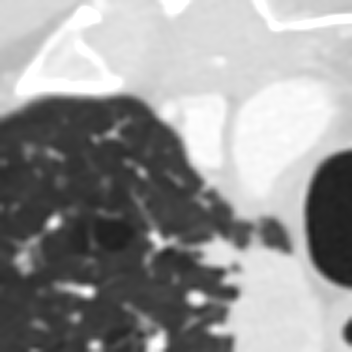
Thoracic CT, axial image, magnified, lung window.
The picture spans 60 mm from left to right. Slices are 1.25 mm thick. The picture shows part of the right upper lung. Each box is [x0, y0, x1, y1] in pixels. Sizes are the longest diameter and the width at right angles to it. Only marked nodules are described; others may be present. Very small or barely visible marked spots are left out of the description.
- Findings: This slice shows a nodule of about 5 mm in the right upper lung.
- Position: It lies within [210, 247, 235, 265].